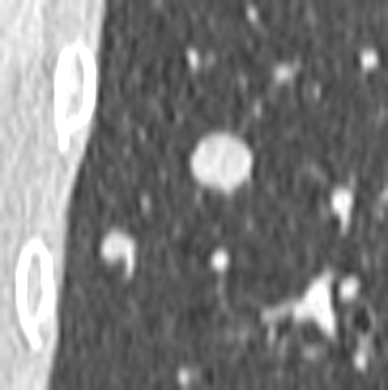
CT of the lungs, coronal reformat, magnified, lung window.
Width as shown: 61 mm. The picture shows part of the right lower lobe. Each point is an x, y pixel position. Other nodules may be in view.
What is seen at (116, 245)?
Nodule in the right lung, about 0.6 x 0.5 cm.
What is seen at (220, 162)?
Round solid nodule in the right lower lobe, about 1.1 x 1.0 cm. It is dense throughout, with no ground-glass part.